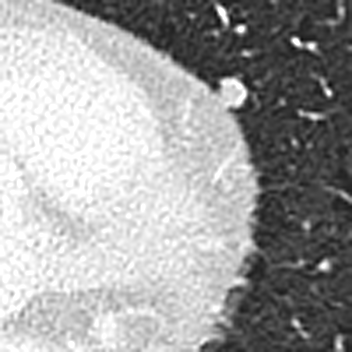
Thoracic CT, targeted transverse slice, lung window (level -500, width 1500 HU).
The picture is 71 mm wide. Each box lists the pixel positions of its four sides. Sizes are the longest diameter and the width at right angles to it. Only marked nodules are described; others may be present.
Findings: There is a solid nodule in the lung, measuring about 6 mm. It lies within left=222, top=81, right=245, bottom=108.